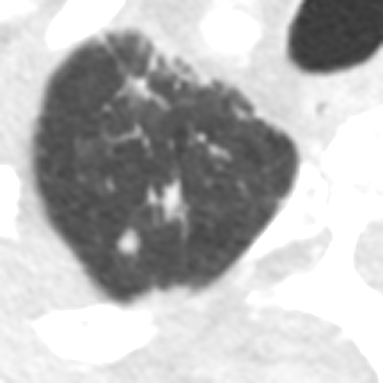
Chest CT, three enlarged axial slices from top to bottom, lung window.
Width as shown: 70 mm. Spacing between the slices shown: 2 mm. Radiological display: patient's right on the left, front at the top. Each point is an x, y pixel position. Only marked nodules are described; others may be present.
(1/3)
Two nodules are seen on this slice. (1) 6 mm nodule, peripheral, at (130, 243). (2) Solid nodule, 9 x 4 mm, at (173, 195).
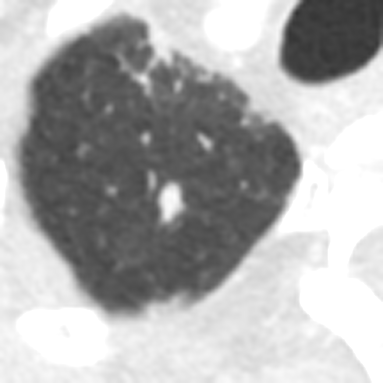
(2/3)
A solid nodule is seen in the lung; it measures about 8 x 5 mm on this slice. Position: (172, 200).
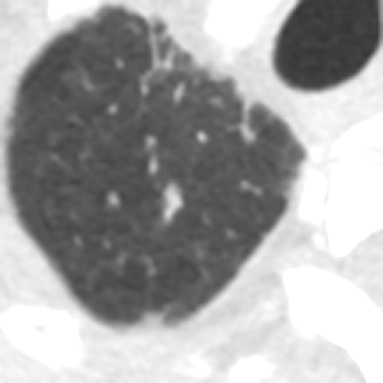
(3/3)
A solid nodule is seen in the lung; it measures about 8 x 4 mm on this slice. Location on the image: (173, 199).
Conclusion: These slices show multiple nodules.